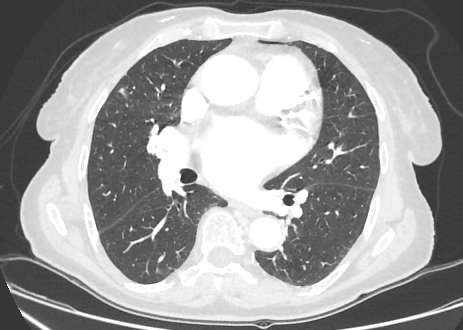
Thoracic CT with intravenous contrast, axial slice, lung window.
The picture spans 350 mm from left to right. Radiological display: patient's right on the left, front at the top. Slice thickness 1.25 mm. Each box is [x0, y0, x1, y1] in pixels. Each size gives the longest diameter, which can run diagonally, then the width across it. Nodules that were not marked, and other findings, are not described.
Solid pulmonary nodule in the right mid zone, anteriorly, about 6 by 4 mm. It lies within [118, 89, 125, 95].